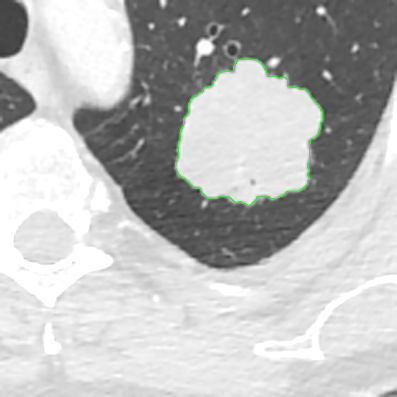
Thoracic CT, enlarged axial slice, lung window settings.
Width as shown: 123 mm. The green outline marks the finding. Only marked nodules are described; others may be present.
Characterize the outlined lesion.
Solid mass in the lung, subpleural, about 47 by 44 mm.